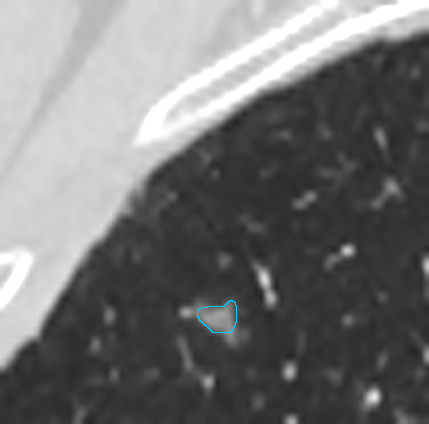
CT of the lungs, targeted sagittal reformat, lung window settings.
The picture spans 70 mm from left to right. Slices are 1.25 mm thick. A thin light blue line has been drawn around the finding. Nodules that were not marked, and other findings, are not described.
{"findings": "Nodule in the lung, about 6 mm."}